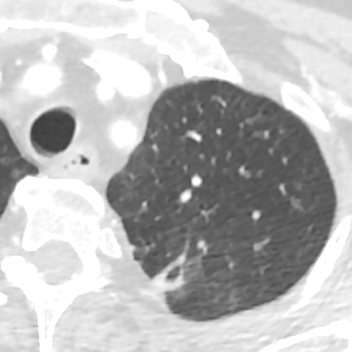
CT of the lungs, eight magnified axial slices from top to bottom, lung window (level -600, width 1600 HU).
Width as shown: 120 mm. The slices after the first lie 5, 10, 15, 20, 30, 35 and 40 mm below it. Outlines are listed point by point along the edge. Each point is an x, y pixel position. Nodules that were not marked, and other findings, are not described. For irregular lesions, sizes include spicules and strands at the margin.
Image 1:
Solid nodule in the lung, about 0.9 x 0.8 cm. Its outline runs through 165,270 155,278 155,282 164,291 170,292 179,287 181,279 167,281.
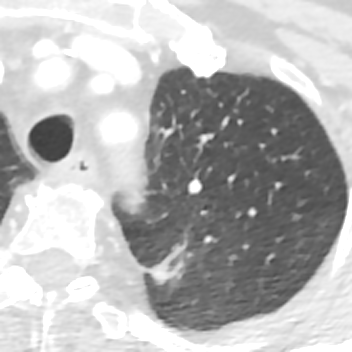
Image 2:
There is a solid nodule in the lung, measuring about 0.9 x 0.7 cm. Its outline runs through 168,260 152,268 151,272 163,280 173,278 178,268 169,268.
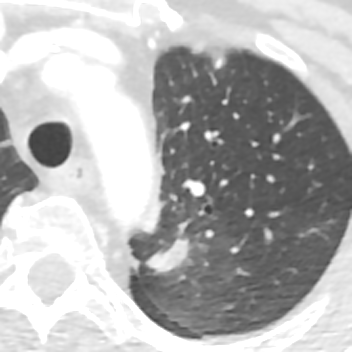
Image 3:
This slice shows a solid nodule of about 1.5 x 0.8 cm in the lung. Outline: 186,243 177,242 167,252 151,257 147,264 158,271 178,269 186,255.
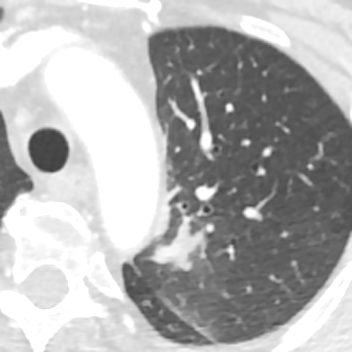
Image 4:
This slice shows a solid nodule of about 1.8 x 1.7 cm in the lung. Outline: 185,216 175,241 168,247 159,247 153,258 157,261 174,259 187,269 187,252 202,235 199,233 190,237 187,234 189,218.
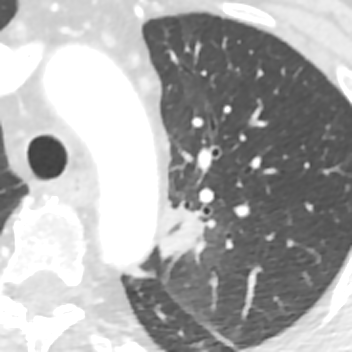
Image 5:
There is a solid nodule in the lung, measuring about 1.9 x 1.7 cm. Outline: 202,221 183,209 167,205 167,231 169,232 177,222 182,225 177,233 163,238 161,259 173,259 191,250 200,241 206,229.
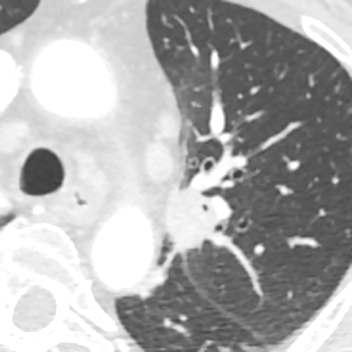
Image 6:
This slice shows a solid nodule of about 2.2 x 1.8 cm in the lung, abutting the mediastinal or hilar structures. It is of uniform soft-tissue density and hides the vessels within it. Outline: 183,191 175,195 168,206 168,240 178,253 190,253 200,249 202,241 219,222 219,217 211,205 207,212 202,207 207,203 205,199 191,191.
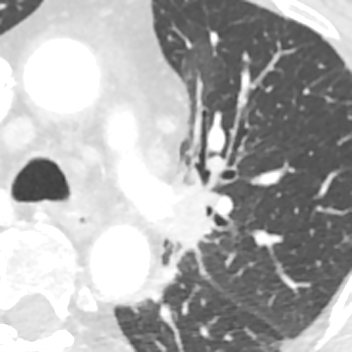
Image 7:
This slice shows a solid nodule of about 2.1 x 1.5 cm in the lung, against the mediastinum or hilum. Its edge follows 212,191 182,199 176,205 166,226 166,232 171,238 185,246 191,246 211,232 213,224 204,209 217,201.
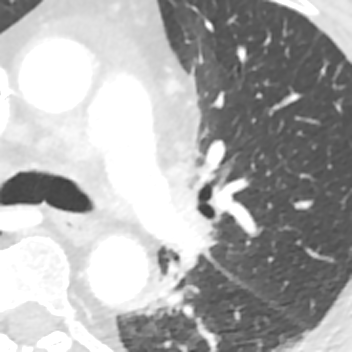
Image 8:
Solid nodule in the lung, about 1.8 x 0.7 cm. Its outline runs through 179,193 179,208 186,219 199,232 211,234 192,195 187,191.
Conclusion: Solid nodule in the lung, up to 2.2 cm on these images.